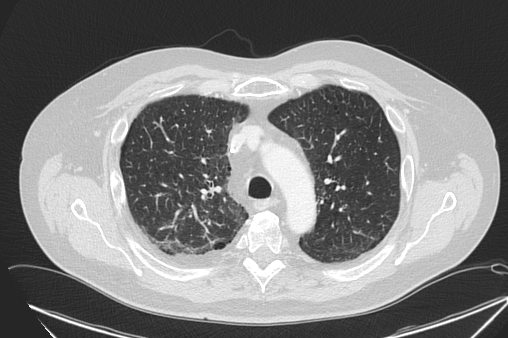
Chest CT, contrast-enhanced, five axial slices from top to bottom, lung window (level -500, width 1500 HU).
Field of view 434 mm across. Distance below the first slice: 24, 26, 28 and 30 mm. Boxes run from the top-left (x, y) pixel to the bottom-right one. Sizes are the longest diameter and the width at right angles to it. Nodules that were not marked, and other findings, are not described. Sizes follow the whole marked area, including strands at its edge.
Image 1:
No nodule is recorded at this level.
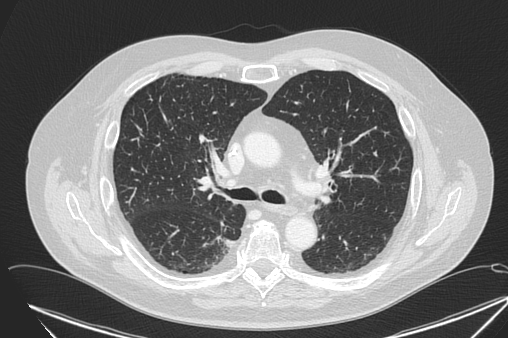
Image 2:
A solid nodule is seen in the mid zone of the right lung, posteriorly; it measures about 11 x 8 mm on this slice. It lies within (223, 238) to (235, 247).
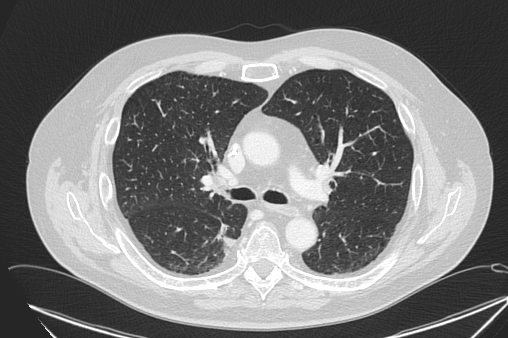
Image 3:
At this level it is about 11 x 10 mm. Location on the image: (224, 237) to (235, 248).
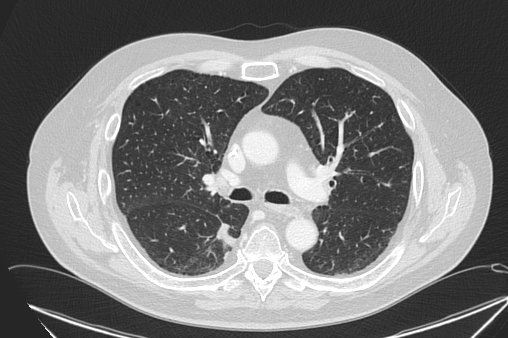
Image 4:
At this level it is about 22 x 15 mm. Its bounding box is (217, 224) to (236, 247).
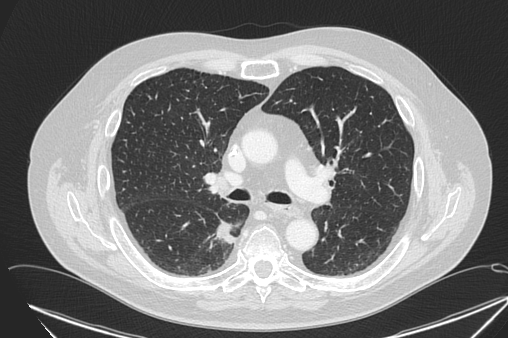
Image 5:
About 24 x 16 mm here. It is of uniform soft-tissue density and hides the vessels within it. It lies within (217, 220) to (236, 244).
IMPRESSION: Solid nodule in the right mid zone, up to 24 mm on these images.